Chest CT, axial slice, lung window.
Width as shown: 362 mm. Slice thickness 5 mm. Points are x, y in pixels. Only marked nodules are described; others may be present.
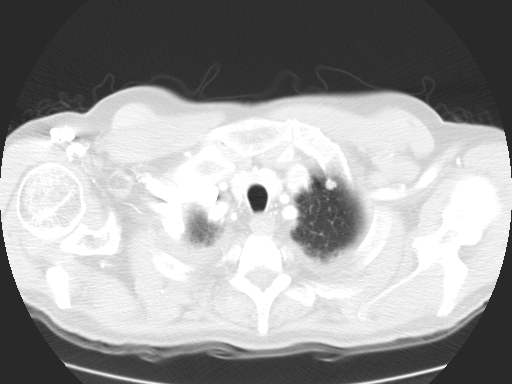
- Findings: A round nodule is seen in the left apical lung, anterior, in contact with the chest wall pleura; it measures about 0.9 x 0.8 cm on this slice.
- Position: It lies at (330, 184).